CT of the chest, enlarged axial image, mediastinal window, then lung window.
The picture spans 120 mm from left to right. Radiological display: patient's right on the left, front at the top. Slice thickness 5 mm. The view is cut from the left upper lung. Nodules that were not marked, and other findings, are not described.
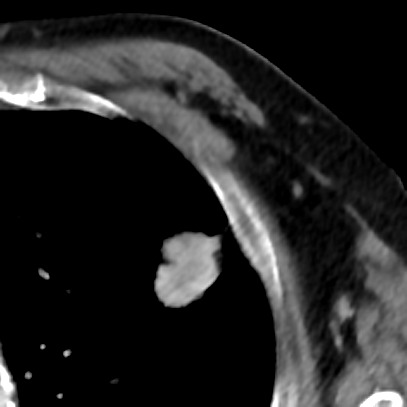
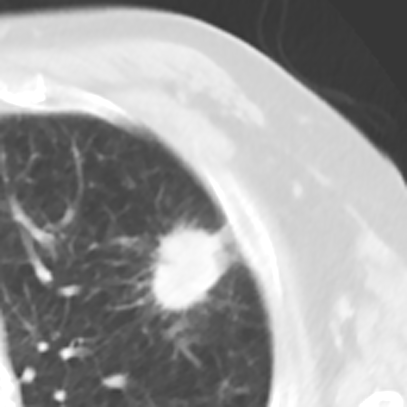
- Findings: There is a solid lung mass in the left upper lung, measuring about 31 by 23 mm.
- Appearance: It is of uniform soft-tissue density and hides the vessels within it.
- Impression: Left upper zone: solid lung mass, 31 mm.